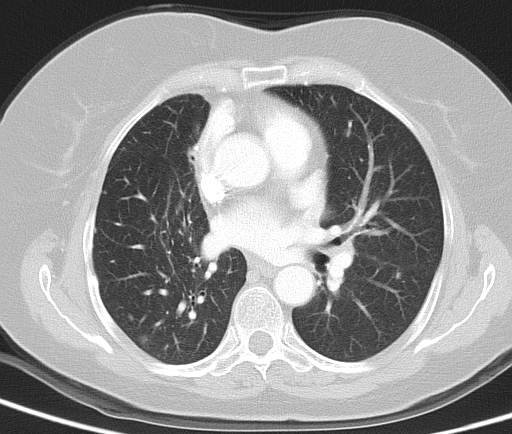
CT of the chest, transverse slice, lung window (level -450, width 1500 HU).
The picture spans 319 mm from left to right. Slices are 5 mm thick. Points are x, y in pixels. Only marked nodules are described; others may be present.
This slice shows two pulmonary nodules. (1) Nodule, 0.3 x 0.2 cm, in the right lung, abutting the pleura, at (105, 193). (2) Nodule, 0.4 x 0.4 cm, in the left mid lung, at (399, 274).